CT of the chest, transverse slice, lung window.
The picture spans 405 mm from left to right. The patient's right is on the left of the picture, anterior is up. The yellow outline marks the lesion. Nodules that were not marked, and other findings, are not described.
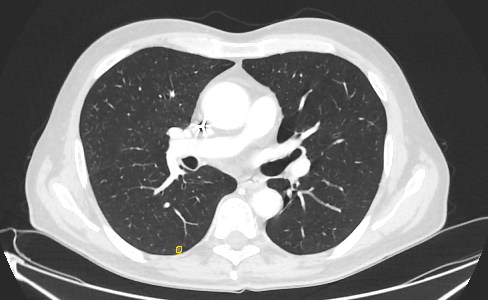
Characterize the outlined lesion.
A pulmonary nodule is seen in the right mid zone, posterior; it measures about 5 mm on this slice.